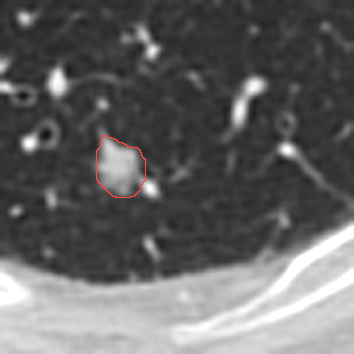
Thoracic CT, axial slice, magnified, lung window (level -450, width 1500 HU).
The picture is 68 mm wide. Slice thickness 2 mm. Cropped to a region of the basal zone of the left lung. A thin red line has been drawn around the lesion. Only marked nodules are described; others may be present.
FINDINGS: A solid nodule is seen in the left basal zone, surrounded by aerated lung; it measures about 12 by 9 mm on this slice.
Conclusion: Solid nodule in the basal zone of the left lung, 12 mm.